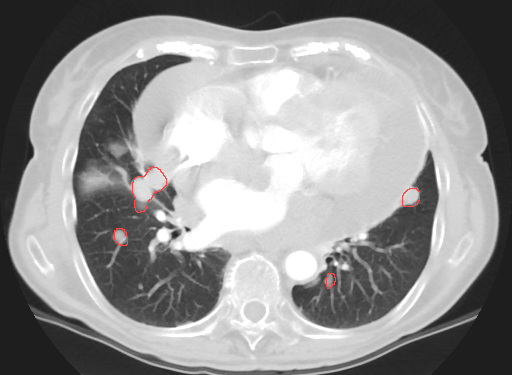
Chest CT, contrast-enhanced, transverse slice, lung window (level -450, width 1500 HU).
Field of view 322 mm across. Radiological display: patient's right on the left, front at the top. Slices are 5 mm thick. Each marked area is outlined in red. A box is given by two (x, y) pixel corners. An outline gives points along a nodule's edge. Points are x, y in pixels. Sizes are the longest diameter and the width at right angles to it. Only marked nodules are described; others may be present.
- Findings: Four nodules are seen on this slice. (1) 11 by 7 mm lung nodule in the right lung, surrounded by aerated lung, within (115, 229)-(126, 244). (2) 30 by 19 mm solid lung nodule in the right mid zone, abutting the mediastinal or hilar structures, outline (156, 168) (152, 167) (144, 177) (138, 177) (134, 180) (133, 192) (136, 197) (135, 206) (138, 211) (143, 210) (146, 201) (152, 193) (165, 184) (164, 177). (3) 9 by 5 mm lung nodule in the left lower lung, within (327, 274)-(334, 287). (4) 12 by 10 mm lung nodule in the left lung, subpleural, outline (415, 189) (410, 189) (404, 194) (404, 205) (412, 205) (416, 203) (418, 199) (418, 192).
- Impression: Four pulmonary nodules in both lungs, the largest 30 mm on this slice.